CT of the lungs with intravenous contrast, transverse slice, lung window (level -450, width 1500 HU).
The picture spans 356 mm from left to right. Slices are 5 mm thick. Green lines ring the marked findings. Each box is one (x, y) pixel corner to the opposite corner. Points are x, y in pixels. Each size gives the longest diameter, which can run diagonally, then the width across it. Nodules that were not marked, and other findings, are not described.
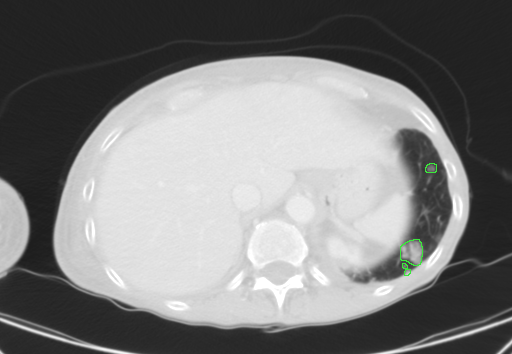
{"findings": "This slice shows four pulmonary nodules. (1) 4 by 2 mm lung nodule in the left lower zone, posterior, close to the pleura, at (404, 265). (2) 4 mm lung nodule in the lower zone of the left lung, posterior, in contact with the chest wall pleura, at (407, 272). (3) Lung nodule, 18 by 17 mm, in the left lower lobe, posteriorly, within (401, 240) to (421, 264). (4) 7 mm lung nodule in the lower zone of the left lung, within (426, 164) to (435, 171)."}